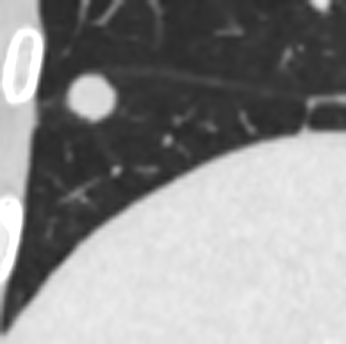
CT of the chest, coronal reformat, magnified, lung window.
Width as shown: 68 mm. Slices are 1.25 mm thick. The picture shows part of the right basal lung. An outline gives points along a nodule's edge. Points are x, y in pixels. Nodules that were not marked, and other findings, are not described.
Description: There is a round solid nodule in the right basal lung, measuring about 9 mm. It is dense throughout, with no ground-glass part. Its edge follows 86,77 74,93 76,110 80,115 111,115 112,91 97,76.
IMPRESSION: Solid nodule in the basal zone of the right lung, 9 mm in average diameter.